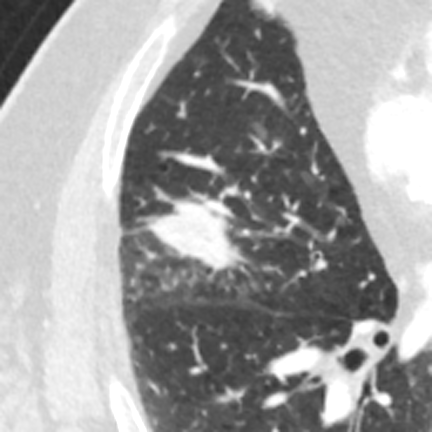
Chest CT, targeted axial slice, lung window.
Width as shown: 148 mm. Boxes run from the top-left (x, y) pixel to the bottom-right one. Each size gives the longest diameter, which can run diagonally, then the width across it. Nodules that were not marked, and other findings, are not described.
On this image: This slice shows a solid mass of about 3.2 x 1.6 cm in the lung, peripheral. Its bounding box is (150, 209) to (234, 267).